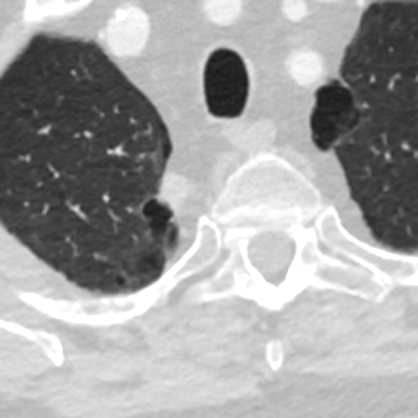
Thoracic CT, eight enlarged axial slices from top to bottom, lung window (level -450, width 1500 HU).
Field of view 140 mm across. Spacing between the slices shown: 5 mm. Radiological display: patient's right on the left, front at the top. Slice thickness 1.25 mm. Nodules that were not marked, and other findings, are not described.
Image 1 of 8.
This slice shows a solid mass of about 1.5 x 1.2 cm in the lung. It is larger on the slices below.
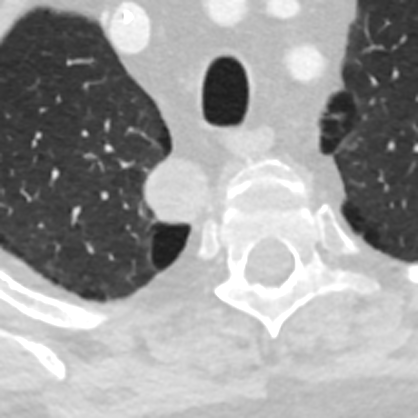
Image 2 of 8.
The mass measures about 2.3 x 2.2 cm here.
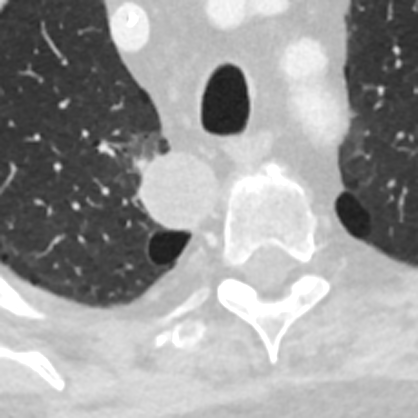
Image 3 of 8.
About 3.0 x 2.6 cm here.
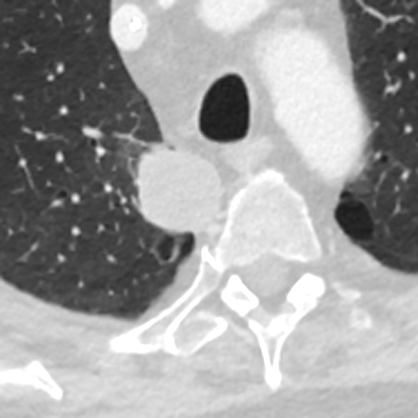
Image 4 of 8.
About 3.2 x 2.9 cm here.
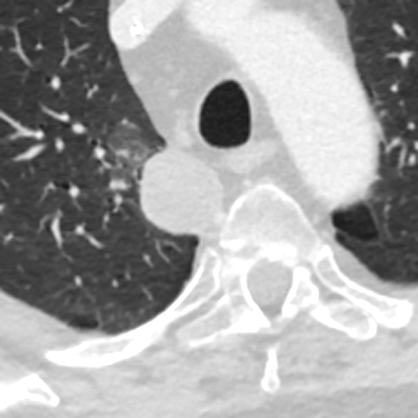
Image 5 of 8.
It measures about 3.1 x 2.8 cm on this slice. It is of uniform soft-tissue density and hides the vessels within it.
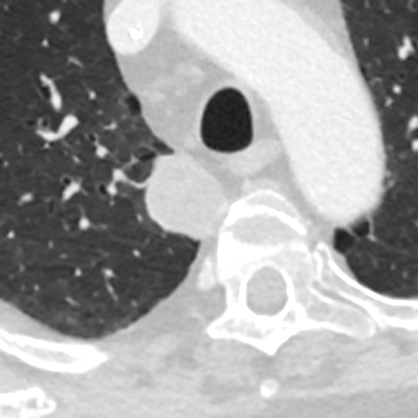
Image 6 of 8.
It measures about 3.1 x 2.6 cm on this slice.
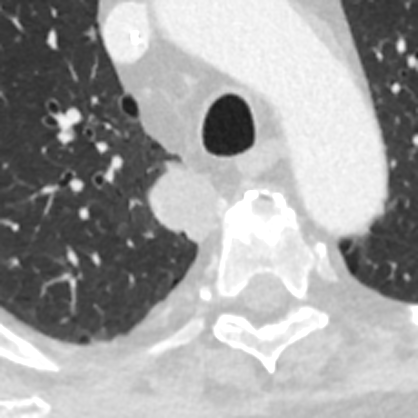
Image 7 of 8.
It measures about 2.8 x 2.3 cm on this slice.
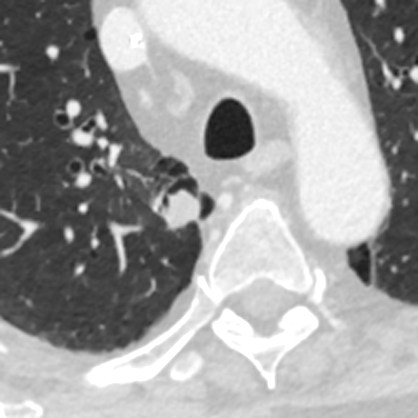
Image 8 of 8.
At this level it is about 1.3 x 1.1 cm. It is larger on the slices above.
IMPRESSION: Solid mass in the lung, up to 3.2 cm on these images. A lung mass over 3 cm is treated as cancer until proven otherwise and usually needs PET/CT and tissue sampling.